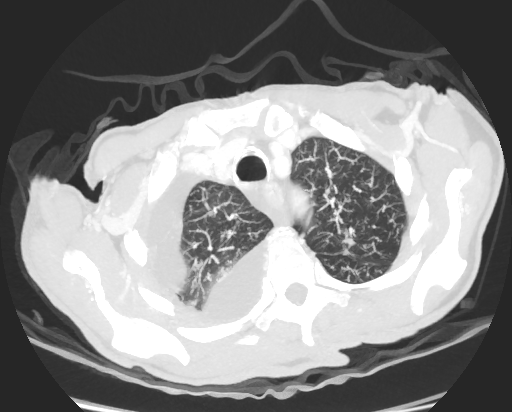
Chest CT, 9 mm axial MIP, lung window.
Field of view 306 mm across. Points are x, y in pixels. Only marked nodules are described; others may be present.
On this image: Cluster of touching nodules or irregular nodule in the left apical zone, posteriorly, about 1.5 x 0.9 cm. Position: (350, 241).